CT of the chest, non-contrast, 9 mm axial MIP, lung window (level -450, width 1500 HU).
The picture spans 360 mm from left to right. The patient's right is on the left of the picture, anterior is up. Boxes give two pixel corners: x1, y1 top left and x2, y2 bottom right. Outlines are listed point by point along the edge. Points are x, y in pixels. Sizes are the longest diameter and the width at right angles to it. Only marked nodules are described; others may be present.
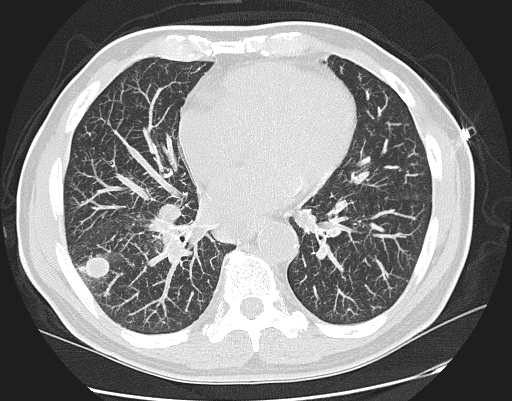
Description: There are two pulmonary nodules on this projection. (1) Solid pulmonary nodule, 2.3 x 1.6 cm, in the right lung, posteriorly, within x1=78 y1=257 x2=109 y2=278. (2) Solid lung mass, 1.7 x 1.5 cm, in the mid zone of the right lung, outline 163,206 159,211 158,220 164,223 175,223 181,215 179,209 174,205.
Conclusion: Multiple pulmonary nodules in the right lung, up to 2.3 cm here.